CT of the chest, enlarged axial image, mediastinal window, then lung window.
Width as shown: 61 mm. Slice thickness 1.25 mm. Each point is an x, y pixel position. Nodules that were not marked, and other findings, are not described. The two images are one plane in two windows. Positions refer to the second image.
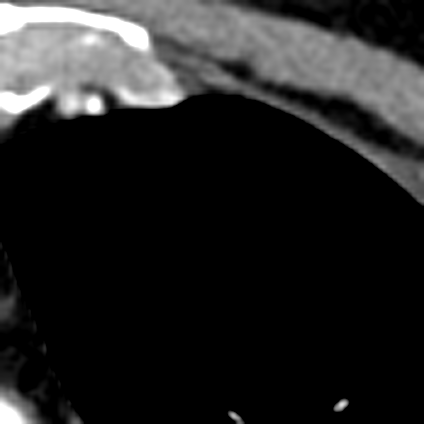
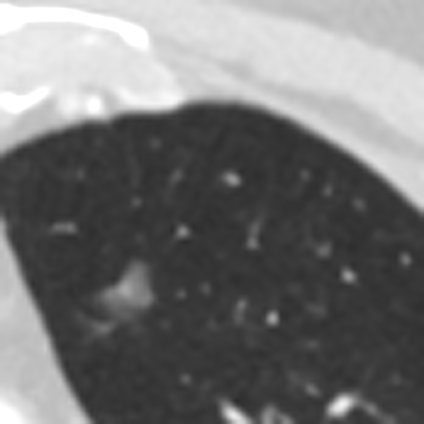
On this image: A pure ground-glass nodule is seen in the lung, away from the chest wall; it measures about 7 mm on this slice. It is not visible on the soft-tissue window. Location on the image: (138, 291).
Summary: Pure ground-glass nodule in the lung, 7 mm.